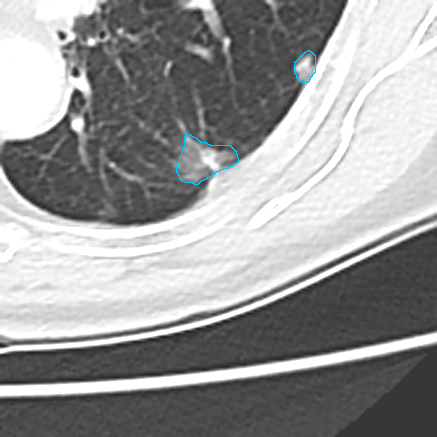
Thoracic CT, axial slice, magnified, lung window.
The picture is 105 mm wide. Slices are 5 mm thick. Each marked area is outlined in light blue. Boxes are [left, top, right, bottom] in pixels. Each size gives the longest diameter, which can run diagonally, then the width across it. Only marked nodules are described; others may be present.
Findings: This slice shows two pulmonary nodules. (1) Solid nodule, 1.4 x 1.2 cm, within [178, 136, 236, 182]. (2) Nodule, 0.7 x 0.4 cm, in contact with the chest wall pleura, within [296, 52, 313, 80].
Conclusion: Multiple pulmonary nodules, up to 1.4 cm here.